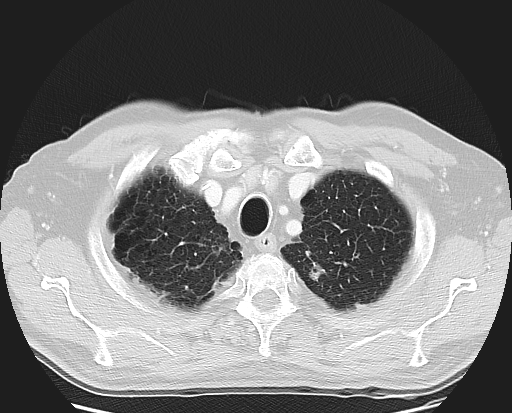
Thoracic CT with intravenous contrast, series of four axial images, cranial to caudal, lung window settings.
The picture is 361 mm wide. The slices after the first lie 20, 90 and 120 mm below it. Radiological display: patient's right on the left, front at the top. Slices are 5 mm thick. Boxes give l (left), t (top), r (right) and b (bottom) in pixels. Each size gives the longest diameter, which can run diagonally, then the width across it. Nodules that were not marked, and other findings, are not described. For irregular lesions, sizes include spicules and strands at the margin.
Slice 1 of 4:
A nodule is seen in the left upper lobe, posterior, away from the chest wall; it measures about 1.0 x 0.9 cm on this slice. Its bounding box is l=309, t=267, r=323, b=279.
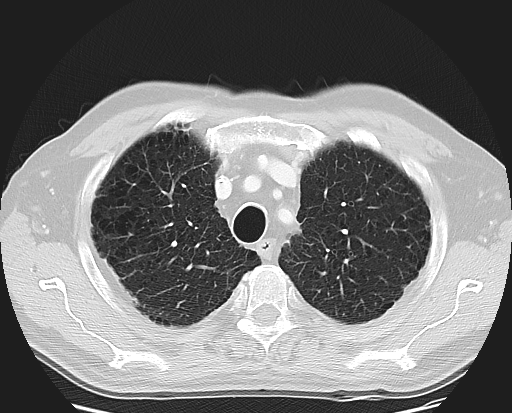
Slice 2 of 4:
No nodule is recorded at this level.
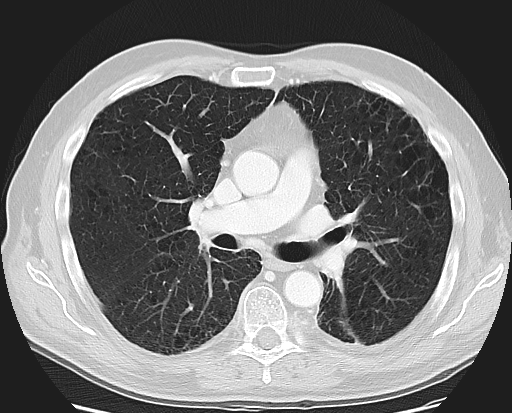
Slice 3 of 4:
No nodule is recorded at this level.
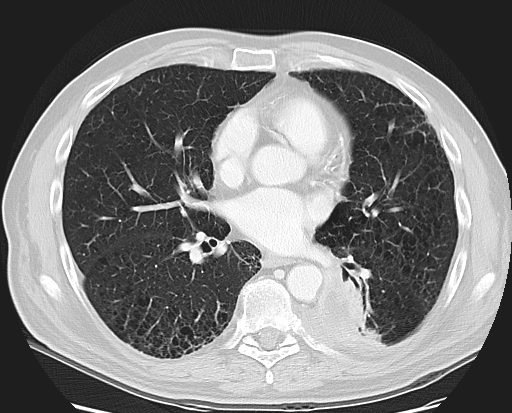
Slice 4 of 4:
There is an irregular solid lung mass in the left lung, posteriorly, measuring about 7.9 x 4.9 cm. Position: l=303, t=268, r=407, b=360.
IMPRESSION: Two lesions are seen on these slices in the left lung.